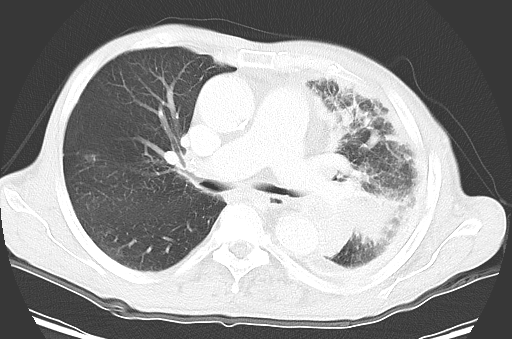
CT of the chest, series of four axial images, cranial to caudal, lung window.
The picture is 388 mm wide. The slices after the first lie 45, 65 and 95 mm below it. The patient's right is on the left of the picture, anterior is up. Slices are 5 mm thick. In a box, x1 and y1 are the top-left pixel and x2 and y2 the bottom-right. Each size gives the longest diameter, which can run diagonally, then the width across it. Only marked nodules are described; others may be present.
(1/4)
Lung nodule in the right lung, away from the chest wall, about 0.8 x 0.5 cm. Its bounding box is x1=85 y1=154 x2=95 y2=161.
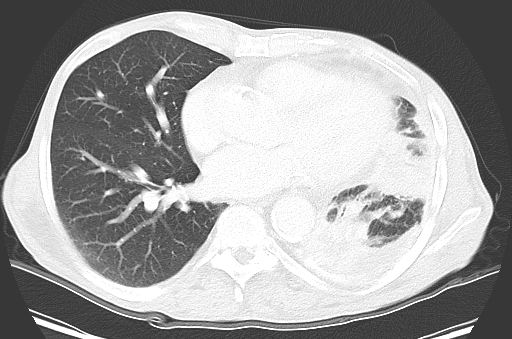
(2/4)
No marked nodule on this slice.
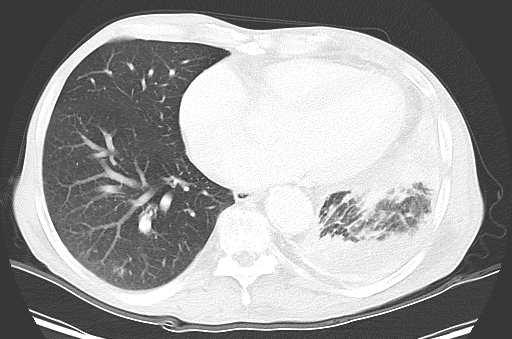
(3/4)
Lung nodule in the right lung, posteriorly, about 1.0 x 0.8 cm. Position: x1=113 y1=266 x2=125 y2=276.
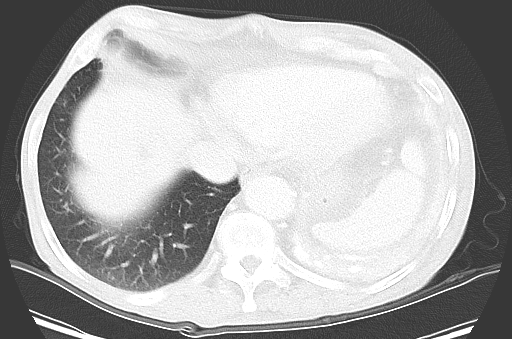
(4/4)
No nodule is marked on this slice.
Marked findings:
These slices show two nodules in the right lung.